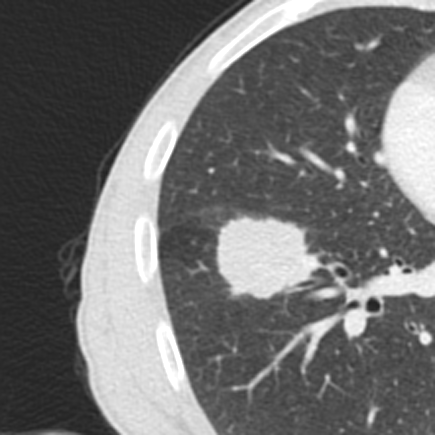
Chest CT, magnified axial slice, lung window settings.
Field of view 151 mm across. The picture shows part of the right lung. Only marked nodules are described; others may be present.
FINDINGS: A solid lung mass is seen in the right lung, away from the chest wall; it measures about 36 x 31 mm on this slice.
IMPRESSION: Solid lung mass in the right lung, 36 mm.